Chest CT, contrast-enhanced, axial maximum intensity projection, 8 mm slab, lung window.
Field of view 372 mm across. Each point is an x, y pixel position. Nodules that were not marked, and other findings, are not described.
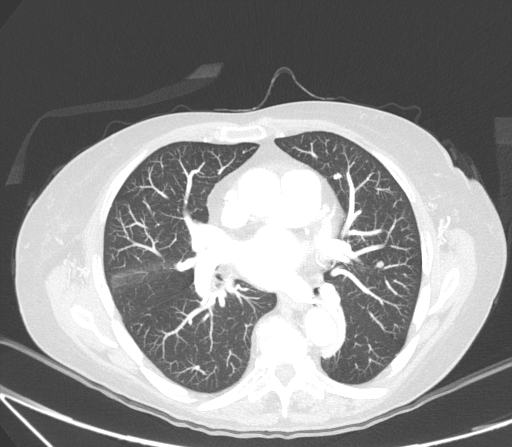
Rounded pulmonary nodule in the left mid lung, about 0.7 x 0.6 cm. Position: (380, 265).